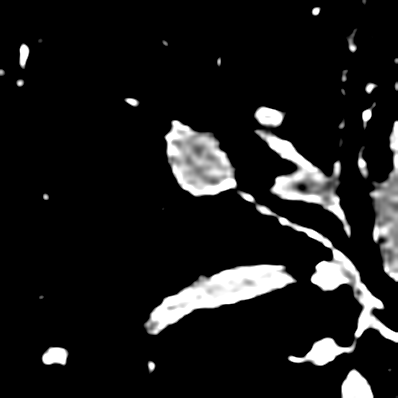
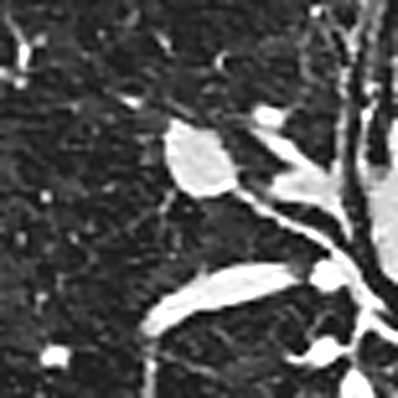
Chest CT, several views of one lung nodule.
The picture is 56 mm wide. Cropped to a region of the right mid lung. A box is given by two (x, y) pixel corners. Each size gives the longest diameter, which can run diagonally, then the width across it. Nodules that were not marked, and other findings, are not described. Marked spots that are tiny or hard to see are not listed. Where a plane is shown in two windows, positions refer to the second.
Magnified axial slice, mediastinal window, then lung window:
Solid lung nodule in the right mid lung, surrounded by aerated lung, about 13 by 9 mm. It is dense throughout, with no ground-glass part. It lies within (165, 124)-(242, 200).
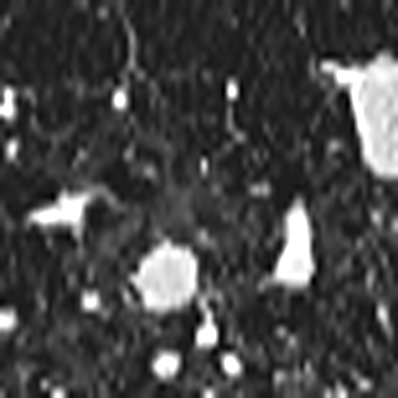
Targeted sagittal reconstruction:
There is a rounded solid lung nodule in the right mid lung, measuring about 10 by 9 mm. Its bounding box is (133, 256)-(200, 317).
Summary: Solid lung nodule in the right mid lung. It has a volume of about 490 mm³ and a craniocaudal extent of 9 mm.